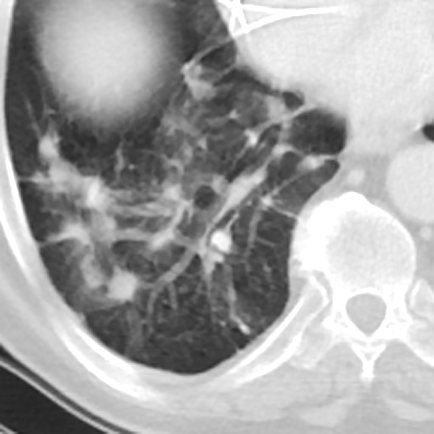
CT of the lungs, targeted axial image, lung window (level -450, width 1500 HU).
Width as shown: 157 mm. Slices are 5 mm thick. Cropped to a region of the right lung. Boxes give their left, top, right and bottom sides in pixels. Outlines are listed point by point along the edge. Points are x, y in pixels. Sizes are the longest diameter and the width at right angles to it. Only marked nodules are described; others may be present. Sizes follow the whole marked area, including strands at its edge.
FINDINGS: At least six lesions are seen on this slice. (1) 48 by 30 mm irregular mass or group of merging nodules in the right lung, within left=37, top=134, right=117, bottom=251. (2) 24 by 17 mm cluster of touching nodules or irregular nodule in the right lung, within left=81, top=259, right=143, bottom=304. (3) 26 by 11 mm cluster of touching nodules or irregular nodule in the right lung, outline (176, 182) (168, 186) (163, 193) (173, 207) (173, 222) (165, 226) (151, 242) (156, 251) (161, 251) (172, 237) (174, 225) (185, 218) (190, 210) (191, 204) (183, 197) (183, 189). (4) 16 by 11 mm irregular nodule or cluster of touching nodules in the right lung, away from the chest wall, within left=182, top=64, right=215, bottom=100. (5) Pulmonary nodule, 5 mm, in the right lung, surrounded by aerated lung, within left=197, top=138, right=207, bottom=149. (6) Pulmonary nodule, 11 by 7 mm, in the right lung, within left=265, top=94, right=288, bottom=119.
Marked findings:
Multiple pulmonary lesions, up to 48 mm here.